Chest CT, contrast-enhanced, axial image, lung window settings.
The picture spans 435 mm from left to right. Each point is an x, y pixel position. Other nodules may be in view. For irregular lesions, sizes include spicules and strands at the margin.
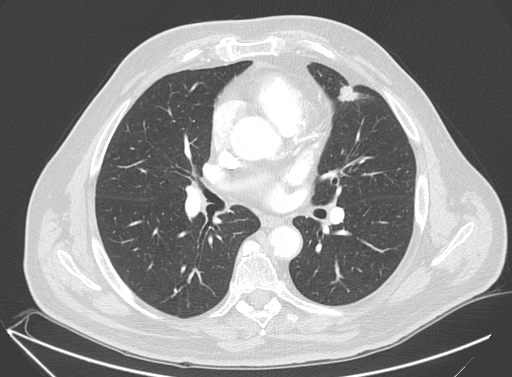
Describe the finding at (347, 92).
Solid pulmonary nodule in the left mid lung, anteriorly, about 15 by 13 mm.